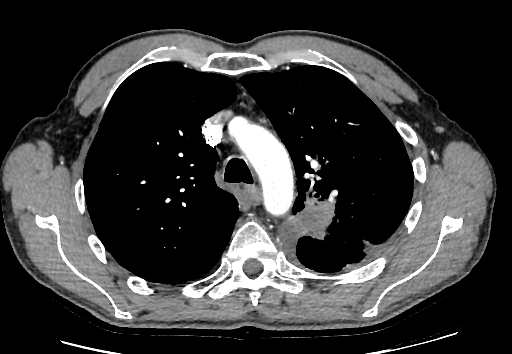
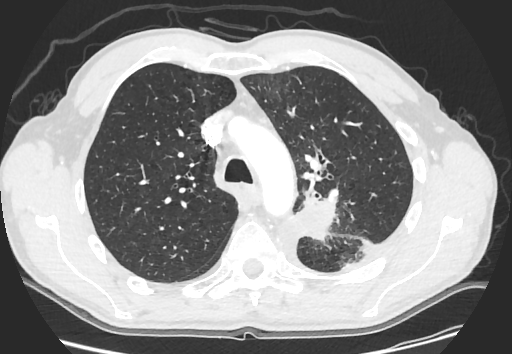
Chest CT, axial slice, shown in a soft-tissue window and a lung window.
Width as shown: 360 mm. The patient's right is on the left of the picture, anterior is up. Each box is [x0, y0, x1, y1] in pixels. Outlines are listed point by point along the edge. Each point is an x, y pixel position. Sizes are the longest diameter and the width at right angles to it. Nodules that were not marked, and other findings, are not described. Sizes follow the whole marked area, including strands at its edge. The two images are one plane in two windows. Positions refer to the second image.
On this image: This slice shows two pulmonary lesions. (1) Solid mass, 5.4 x 4.0 cm, in the left lung, posteriorly, within [281, 196, 334, 272]. (2) Solid nodule, 2.9 x 1.4 cm, in the left lung, posteriorly, outline 379,244 373,243 363,238 360,239 363,243 361,250 365,253 365,255 357,262 352,262 346,265 345,267 361,262 369,257.
Impression: Two pulmonary lesions in the left lung, the largest 5.4 cm on this slice.